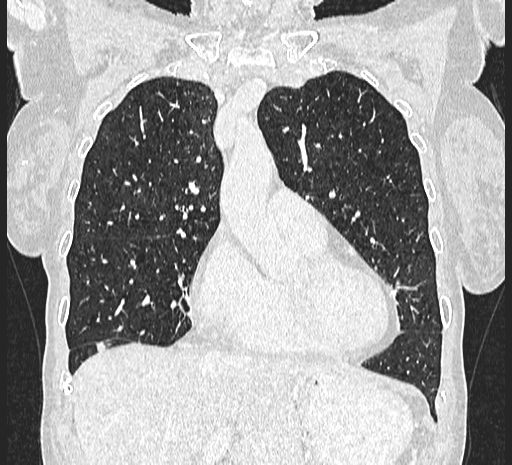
CT of the chest with intravenous contrast, coronal reformat, lung window (level -500, width 1500 HU).
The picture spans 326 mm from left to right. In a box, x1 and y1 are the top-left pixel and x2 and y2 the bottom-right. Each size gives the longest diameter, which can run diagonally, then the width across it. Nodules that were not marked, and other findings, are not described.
{"findings": "A solid nodule is seen in the right lower lung; it measures about 5 mm on this plane.", "position": "Its bounding box is x1=98 y1=343 x2=105 y2=350."}